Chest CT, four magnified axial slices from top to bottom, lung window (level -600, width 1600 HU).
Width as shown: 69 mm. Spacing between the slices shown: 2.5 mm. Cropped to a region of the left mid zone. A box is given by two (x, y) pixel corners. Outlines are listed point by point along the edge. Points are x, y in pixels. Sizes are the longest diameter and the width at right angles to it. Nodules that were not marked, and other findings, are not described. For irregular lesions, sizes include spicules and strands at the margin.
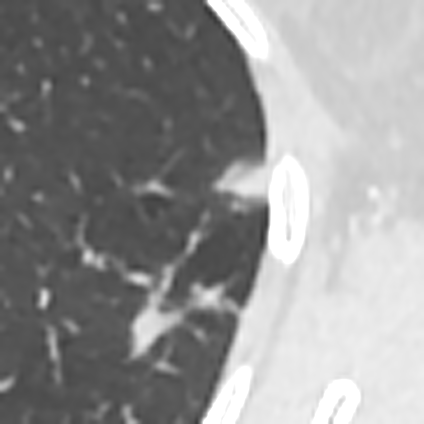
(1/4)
This slice shows two pulmonary nodules. (1) Lung nodule, 1.9 x 0.7 cm, in the left lung, outline (226, 286) (203, 289) (174, 312) (151, 308) (131, 333) (131, 356) (142, 357) (184, 320) (187, 307) (220, 311). (2) Solid lung nodule, 0.9 x 0.7 cm, in the left mid lung, within (216, 163)-(269, 204).
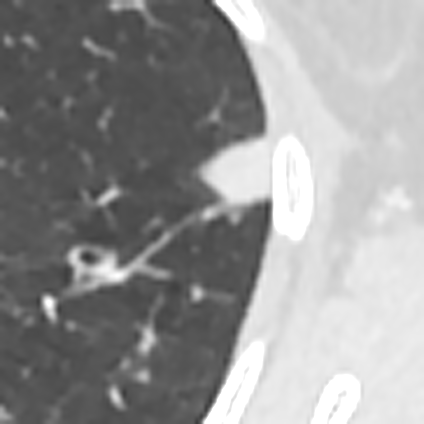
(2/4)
There is a round solid lung nodule in the left mid lung, in contact with the chest wall pleura, measuring about 1.3 x 1.2 cm. Location on the image: (201, 135)-(269, 204).
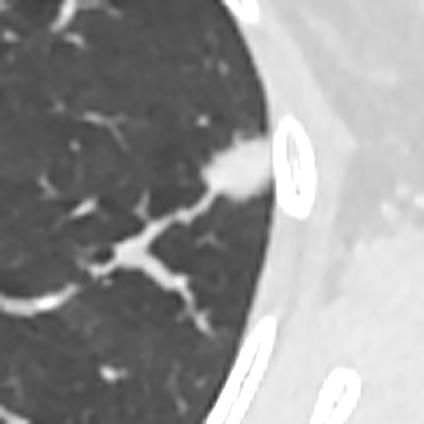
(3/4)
An oval solid lung nodule is seen in the mid zone of the left lung, abutting the pleura; it measures about 1.4 x 0.8 cm on this slice. Position: (205, 140)-(274, 199).
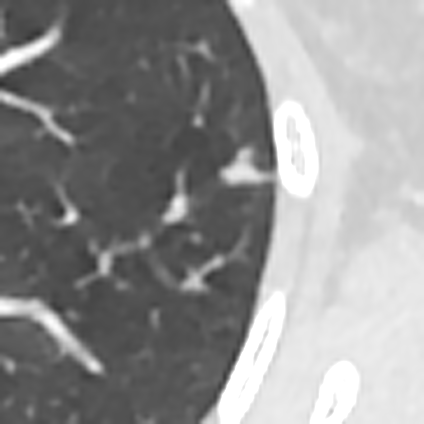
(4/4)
Solid lung nodule in the left mid lung, about 0.9 x 0.7 cm. It is larger on the slices above. It lies within (219, 149)-(274, 190).
IMPRESSION: These slices show two nodules in the left lung.